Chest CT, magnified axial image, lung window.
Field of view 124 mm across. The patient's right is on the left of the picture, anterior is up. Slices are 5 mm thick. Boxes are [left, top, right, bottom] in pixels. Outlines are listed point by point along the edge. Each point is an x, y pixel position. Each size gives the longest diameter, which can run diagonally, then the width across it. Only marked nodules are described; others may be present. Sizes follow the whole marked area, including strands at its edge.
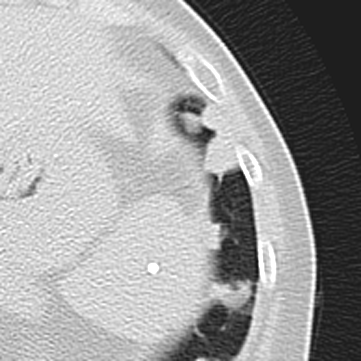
At least three nodules are seen on this slice. (1) Irregular nodule or cluster of touching nodules, 28 by 16 mm, abutting the pleura, outline 181,112 179,124 191,137 199,137 205,127 214,133 205,155 205,170 217,176 235,174 239,170 239,164 209,103 203,106 199,117 189,112. (2) 10 by 5 mm nodule, within [214, 223, 226, 250]. (3) Solid nodule, 14 by 11 mm, outline 248,279 241,281 235,290 222,285 216,289 218,300 229,311 242,310 250,300 252,282.